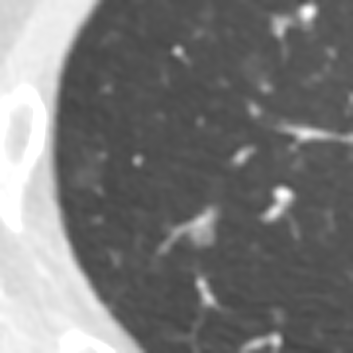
CT of the chest, targeted axial slice, lung window (level -600, width 1500 HU).
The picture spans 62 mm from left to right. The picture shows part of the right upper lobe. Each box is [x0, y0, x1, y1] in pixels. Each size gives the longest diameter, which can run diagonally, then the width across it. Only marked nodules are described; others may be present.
On this image: Pulmonary nodule in the right upper lobe, away from the chest wall, about 0.4 x 0.4 cm. It lies within [192, 228, 215, 250].